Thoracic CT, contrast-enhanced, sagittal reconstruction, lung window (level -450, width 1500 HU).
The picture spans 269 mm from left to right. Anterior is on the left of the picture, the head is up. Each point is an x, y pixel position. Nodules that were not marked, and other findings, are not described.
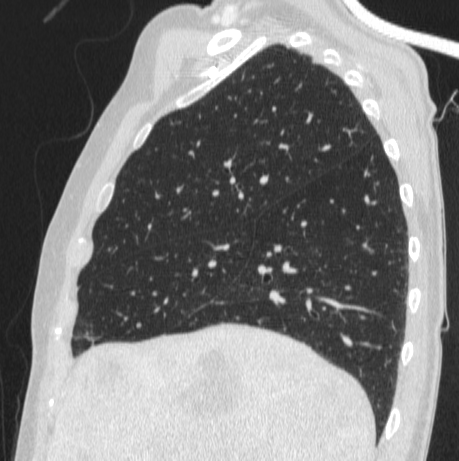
Nodule in the lower zone, anterior, about 0.4 x 0.3 cm. It lies at (139, 325).